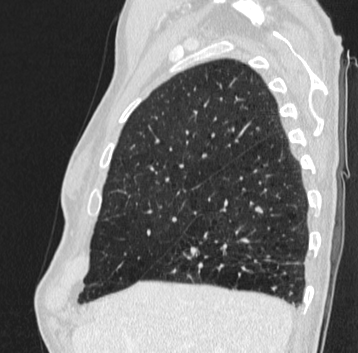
CT of the chest, sagittal reconstruction, lung window.
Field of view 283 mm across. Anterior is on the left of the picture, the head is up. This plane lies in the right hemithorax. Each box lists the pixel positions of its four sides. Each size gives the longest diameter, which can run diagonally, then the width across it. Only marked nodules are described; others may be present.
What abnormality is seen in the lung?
There is an ovoid nodule in the right lung, posterior, measuring about 8 by 6 mm.
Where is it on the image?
Its bounding box is left=255, top=206, right=263, bottom=213.